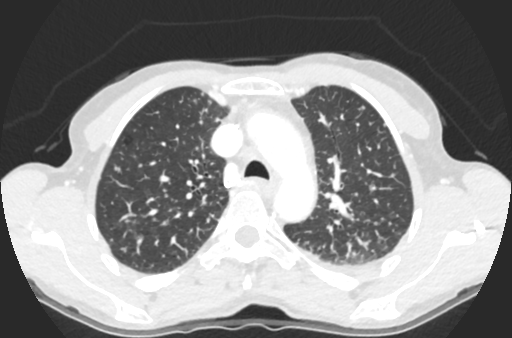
Thoracic CT, series of six axial images, cranial to caudal, lung window (level -550, width 1400 HU).
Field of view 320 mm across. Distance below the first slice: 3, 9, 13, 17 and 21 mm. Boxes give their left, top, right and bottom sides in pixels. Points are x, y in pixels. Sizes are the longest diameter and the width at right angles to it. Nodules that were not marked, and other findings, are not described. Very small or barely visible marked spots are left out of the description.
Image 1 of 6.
This slice shows a lung nodule of about 0.4 x 0.3 cm in the upper zone of the right lung, posteriorly. Location on the image: (164, 223).
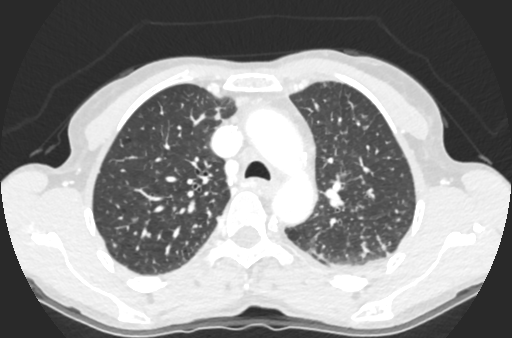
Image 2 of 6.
This slice shows two pulmonary nodules. (1) 0.4 x 0.3 cm lung nodule in the right upper zone, away from the chest wall, at (133, 219). (2) 0.4 x 0.4 cm lung nodule in the right upper lung, anterior, at (218, 116).
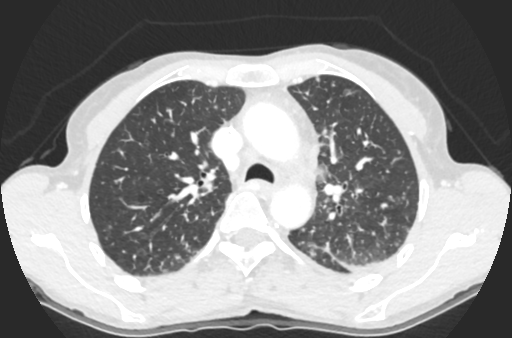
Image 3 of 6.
Solid lung nodule in the upper zone of the left lung, posteriorly, about 0.6 x 0.4 cm. It lies within left=310, top=249, right=316, bottom=257.
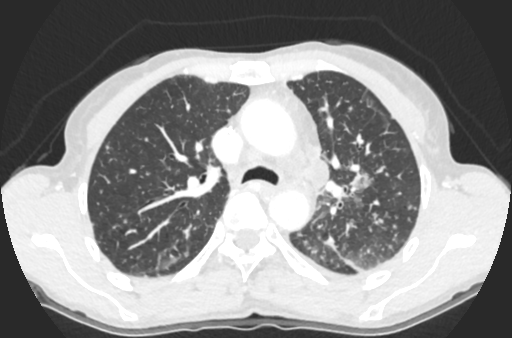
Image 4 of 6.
This slice shows two pulmonary nodules. (1) 0.3 x 0.3 cm lung nodule in the right upper lung, peripheral, at (107, 147). (2) 0.4 x 0.3 cm lung nodule in the left upper lung, posteriorly, subpleural, at (395, 226).
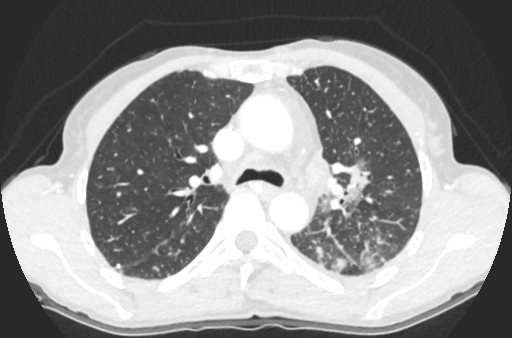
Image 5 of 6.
There are three pulmonary nodules on this slice. (1) 0.4 x 0.3 cm lung nodule in the right lung, away from the chest wall, at (118, 194). (2) 0.6 x 0.4 cm lesion in the left lung, posterior, at (319, 250). (3) 0.9 x 0.7 cm lesion in the left lung, posterior, within left=336, top=258, right=347, bottom=271.
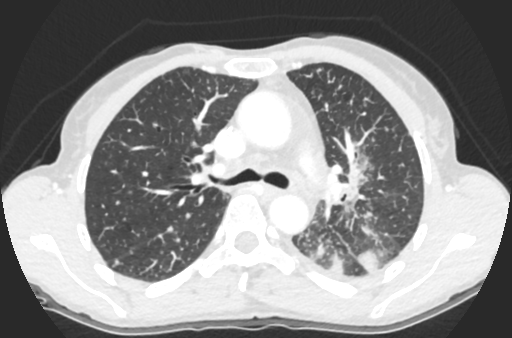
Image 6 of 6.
This slice shows at least five nodules. (1) 0.4 x 0.4 cm lung nodule in the right lung, posteriorly, at (170, 229). (2) 0.4 x 0.4 cm lung nodule in the right lung, surrounded by aerated lung, at (188, 215). (3) Lesion, 0.8 x 0.5 cm, in the left lung, posterior, within left=317, top=245, right=325, bottom=257. (4) Lesion, 1.5 x 1.0 cm, in the left lung, posteriorly, within left=328, top=254, right=347, bottom=273. (5) Lesion, 1.5 x 1.3 cm, in the left lung, posteriorly, within left=357, top=250, right=378, bottom=273.
Impression: These slices show multiple nodules in both lungs.